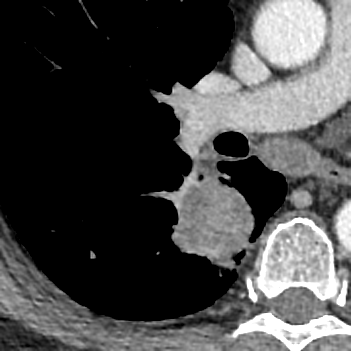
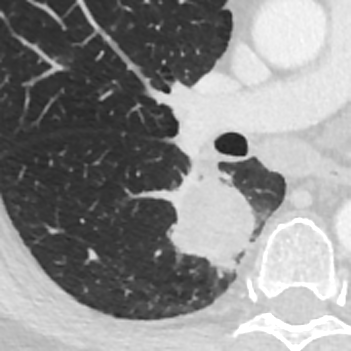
Thoracic CT, one mass in several planes.
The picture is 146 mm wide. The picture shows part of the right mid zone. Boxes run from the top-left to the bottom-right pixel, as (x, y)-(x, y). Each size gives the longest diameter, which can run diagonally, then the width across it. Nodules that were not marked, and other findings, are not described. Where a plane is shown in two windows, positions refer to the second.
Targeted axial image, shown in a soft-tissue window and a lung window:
There is a solid mass in the right mid zone, against the mediastinum or hilum, measuring about 47 x 37 mm. It is of uniform soft-tissue density and hides the vessels within it. It is of soft-tissue attenuation, about 40 HU. Its bounding box is (168, 170)-(252, 276).
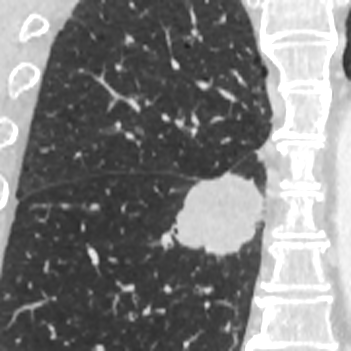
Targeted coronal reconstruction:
About 41 x 35 mm here. Its bounding box is (173, 171)-(263, 257).
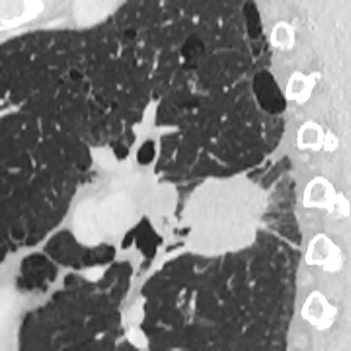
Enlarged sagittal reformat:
About 45 x 34 mm here. Location on the image: (177, 171)-(273, 257).
Conclusion: Solid mass in the right mid lung. It has a volume of about 26 mL and a craniocaudal extent of 36 mm.